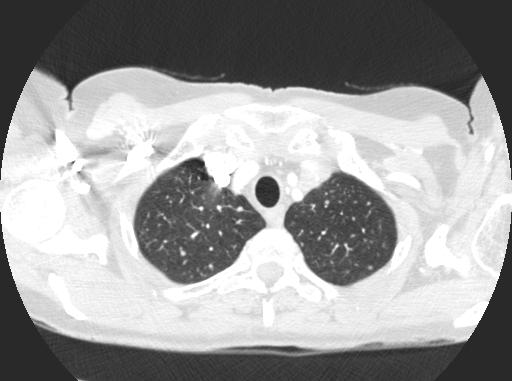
Chest CT, five axial slices from top to bottom, lung window.
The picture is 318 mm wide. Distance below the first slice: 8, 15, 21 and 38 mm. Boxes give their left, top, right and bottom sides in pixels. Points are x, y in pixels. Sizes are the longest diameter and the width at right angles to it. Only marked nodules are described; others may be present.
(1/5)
A nodule is seen in the apical zone of the left lung, posteriorly; it measures about 4 mm on this slice. It lies at (370, 267).
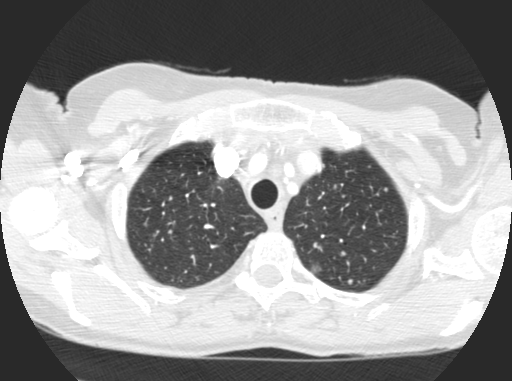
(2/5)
There are two pulmonary nodules on this slice. (1) Nodule, 3 mm, in the left upper zone, posteriorly, subpleural, at (350, 282). (2) Nodule, 3 mm, in the upper zone of the left lung, anteriorly, peripheral, at (386, 189).
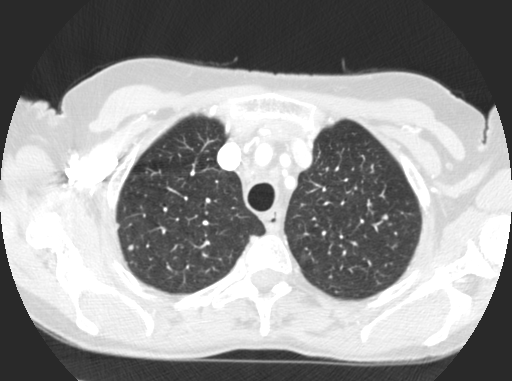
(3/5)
There are two pulmonary nodules on this slice. (1) Nodule, 4 x 2 mm, in the right upper lung, abutting the pleura, at (118, 225). (2) 4 mm nodule in the right upper lung, posteriorly, peripheral, at (131, 248).
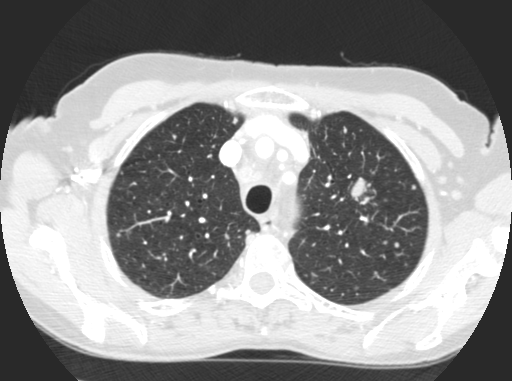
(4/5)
There are two pulmonary nodules on this slice. (1) 13 x 8 mm solid nodule in the left upper zone, within left=351, top=180, right=365, bottom=198. (2) Nodule, 4 mm, in the upper zone of the left lung, subpleural, at (414, 187).
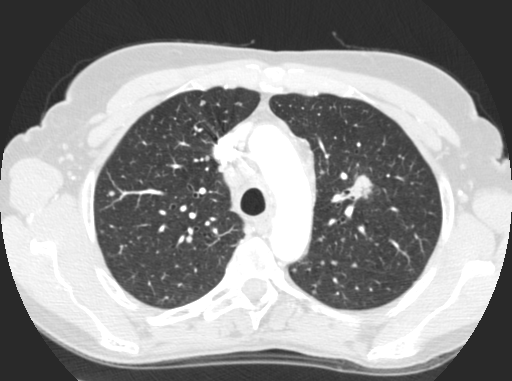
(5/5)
Two nodules are seen on this slice. (1) 4 mm nodule in the right upper zone, close to the pleura, within left=109, top=191, right=115, bottom=196. (2) Solid nodule, 15 x 12 mm, in the left upper zone, within left=352, top=174, right=371, bottom=197.
Impression: These slices show multiple nodules in both lungs.